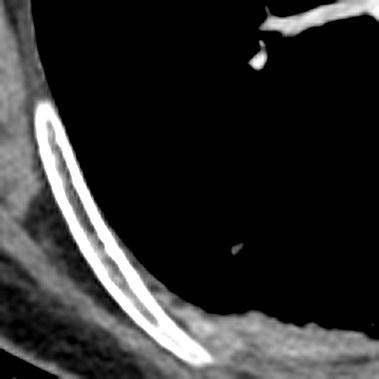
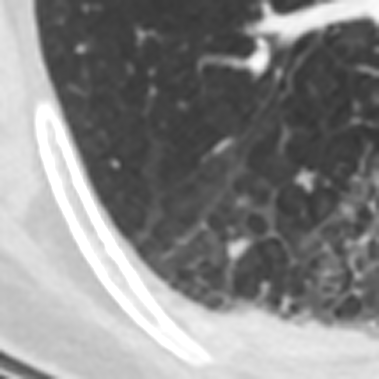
Chest CT, enlarged transverse slice, mediastinal window, then lung window.
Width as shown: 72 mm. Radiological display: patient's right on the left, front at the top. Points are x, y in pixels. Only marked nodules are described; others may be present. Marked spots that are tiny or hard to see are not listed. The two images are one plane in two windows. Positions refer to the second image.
There is a solid nodule in the lung, measuring about 0.6 x 0.4 cm. It lies at (234, 252).